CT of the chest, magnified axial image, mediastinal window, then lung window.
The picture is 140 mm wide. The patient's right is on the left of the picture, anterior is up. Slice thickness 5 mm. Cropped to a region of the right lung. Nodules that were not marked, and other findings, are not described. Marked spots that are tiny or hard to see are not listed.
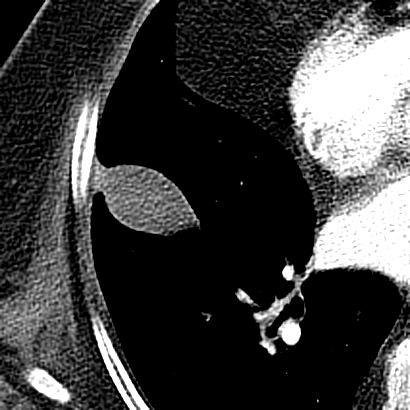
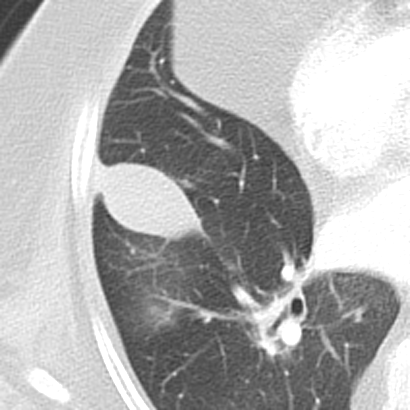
{"findings": "Solid lesion in the right lung, about 44 x 23 mm.", "appearance": "It is dense throughout, with no ground-glass part. On the soft-tissue window it remains visible, about 10 HU.", "impression": "Solid lesion in the right lung, 44 mm."}